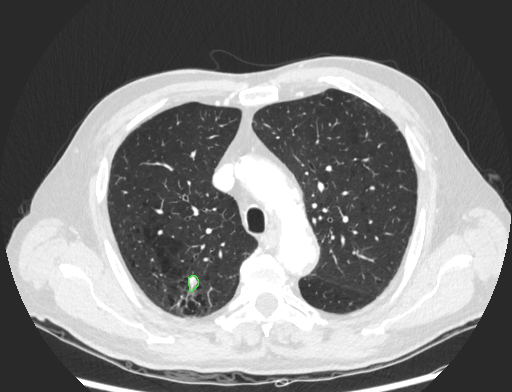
Thoracic CT, axial image, lung window (level -550, width 1400 HU).
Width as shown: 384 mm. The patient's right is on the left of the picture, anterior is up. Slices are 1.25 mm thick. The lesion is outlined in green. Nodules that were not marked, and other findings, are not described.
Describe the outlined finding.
This slice shows a solid nodule of about 11 by 7 mm in the right upper lung, posterior, surrounded by aerated lung.
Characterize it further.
It is of uniform soft-tissue density and hides the vessels within it.